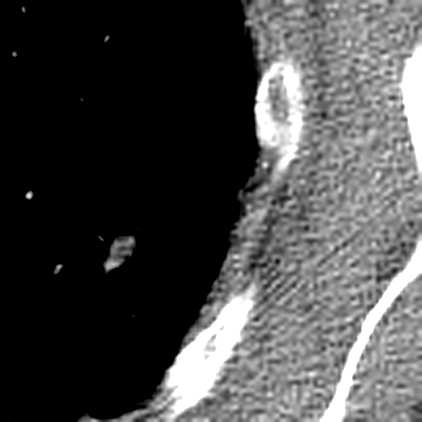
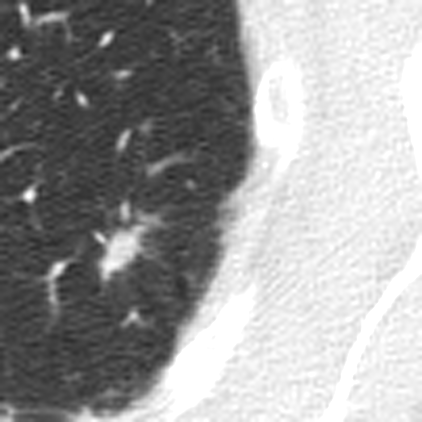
CT of the lungs, targeted transverse slice, shown in a soft-tissue window and a lung window.
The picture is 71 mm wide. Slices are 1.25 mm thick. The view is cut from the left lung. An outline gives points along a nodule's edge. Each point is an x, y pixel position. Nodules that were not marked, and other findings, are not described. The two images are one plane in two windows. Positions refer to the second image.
- Findings: A solid lung nodule is seen in the left lung; it measures about 13 x 6 mm on this slice.
- Position: Its edge follows 156,218 143,215 132,233 113,236 100,263 107,279 132,265.
- Impression: Solid lung nodule in the left lung, 13 mm.